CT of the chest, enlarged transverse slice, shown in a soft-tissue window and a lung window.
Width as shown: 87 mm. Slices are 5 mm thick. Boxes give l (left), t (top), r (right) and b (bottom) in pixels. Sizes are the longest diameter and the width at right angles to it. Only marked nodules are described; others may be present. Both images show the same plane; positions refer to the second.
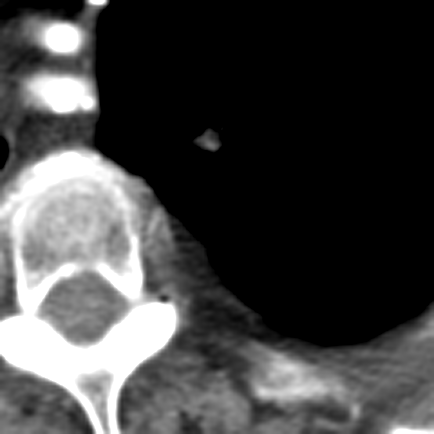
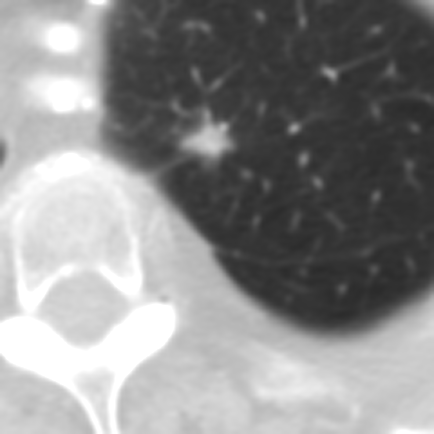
Findings: A nodule is seen in the lung, surrounded by aerated lung; it measures about 10 by 7 mm on this slice. Location on the image: l=186, t=123, r=234, b=158.
Summary: 10 mm nodule in the lung.